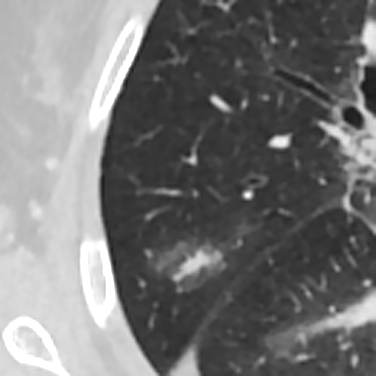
Thoracic CT, five enlarged axial slices from top to bottom, lung window settings.
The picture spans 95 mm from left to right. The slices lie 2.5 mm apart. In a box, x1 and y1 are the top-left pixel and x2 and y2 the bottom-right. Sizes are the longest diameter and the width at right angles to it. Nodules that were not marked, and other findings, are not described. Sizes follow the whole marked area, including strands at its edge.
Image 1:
Nodule in the lung, about 14 x 6 mm. Its bounding box is x1=174 y1=246 x2=222 y2=282.
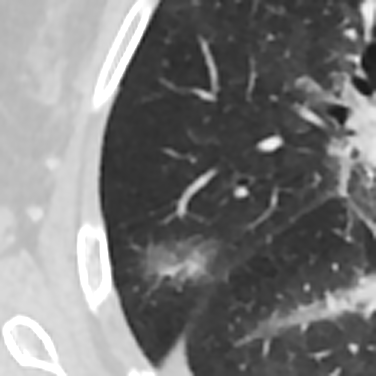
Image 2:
There is a part-solid nodule in the lung, peripheral, measuring about 20 x 14 mm. It has both a ground-glass part and a denser solid part. It lies within x1=145 y1=237 x2=219 y2=291.
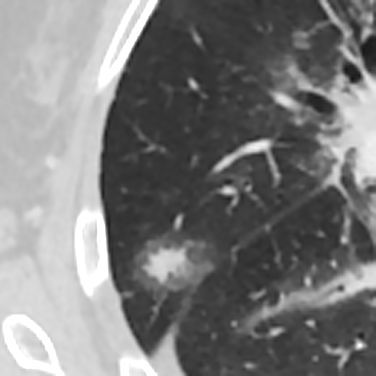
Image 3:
There is a part-solid nodule in the lung, subpleural, measuring about 18 x 14 mm. Location on the image: x1=133 y1=237 x2=201 y2=291.
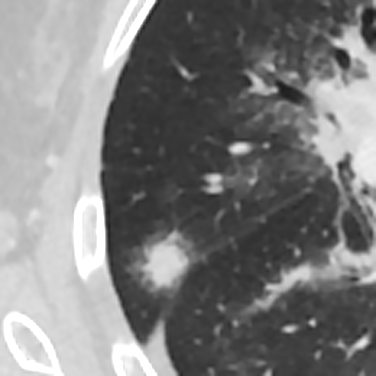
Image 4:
A rounded part-solid nodule is seen in the lung, close to the pleura; it measures about 18 x 16 mm on this slice. It lies within x1=130 y1=232 x2=196 y2=294.
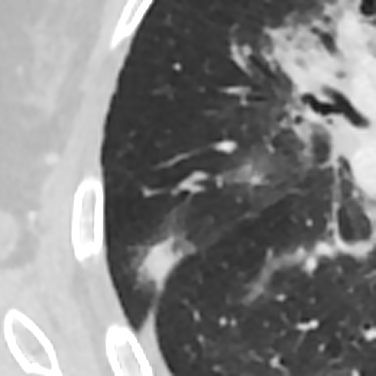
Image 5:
A cluster of touching nodules or irregular nodule is seen in the lung; it measures about 15 x 11 mm on this slice. Position: x1=139 y1=237 x2=186 y2=296.
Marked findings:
Part-solid nodule in the lung, up to 20 mm on these images.